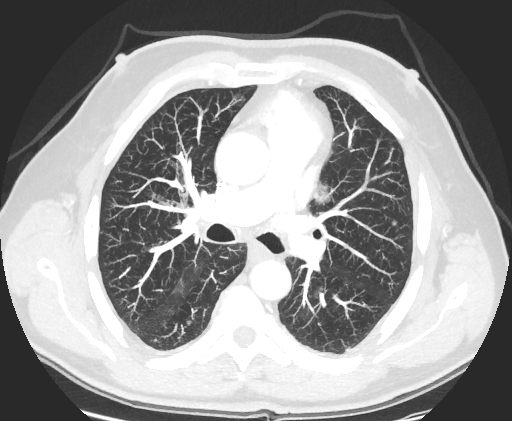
Chest CT with intravenous contrast, axial MIP over 9 mm, lung window settings.
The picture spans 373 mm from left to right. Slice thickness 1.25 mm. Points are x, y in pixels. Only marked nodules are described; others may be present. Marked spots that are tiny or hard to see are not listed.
There is a nodule in the left mid lung, measuring about 17 x 16 mm. Location on the image: (322, 196).